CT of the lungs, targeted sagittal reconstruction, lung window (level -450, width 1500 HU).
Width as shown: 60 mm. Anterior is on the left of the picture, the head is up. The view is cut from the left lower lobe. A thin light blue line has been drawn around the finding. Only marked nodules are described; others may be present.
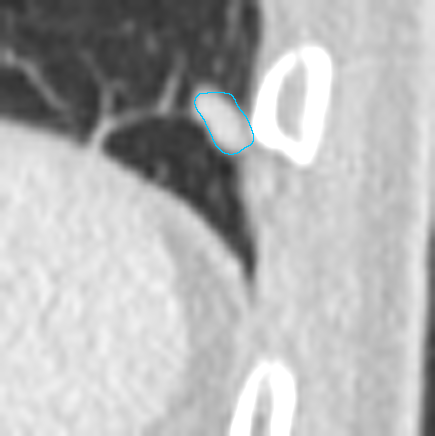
There is an ovoid solid nodule in the left lower lobe, measuring about 10 by 6 mm.